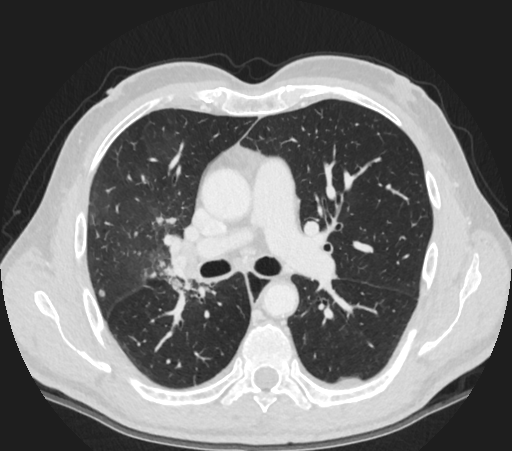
Chest CT, contrast-enhanced, axial slice, lung window settings.
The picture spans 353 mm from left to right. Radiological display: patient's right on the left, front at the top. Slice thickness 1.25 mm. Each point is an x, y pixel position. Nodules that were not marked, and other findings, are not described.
There is a nodule in the right mid lung, peripheral, measuring about 0.5 x 0.4 cm. It lies at (102, 294).